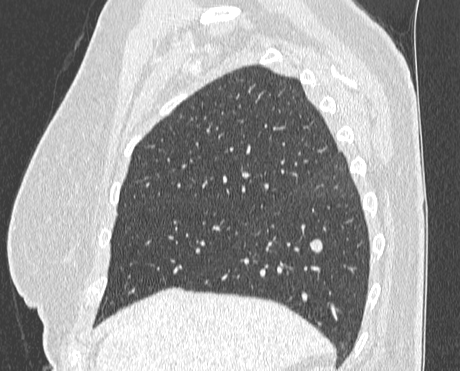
CT of the chest, contrast-enhanced, sagittal reformatted image, lung window.
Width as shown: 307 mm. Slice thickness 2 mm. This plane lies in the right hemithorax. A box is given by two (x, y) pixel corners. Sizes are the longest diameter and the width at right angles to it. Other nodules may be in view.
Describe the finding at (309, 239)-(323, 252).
Rounded solid nodule in the right lower lobe, posterior, about 11 by 10 mm.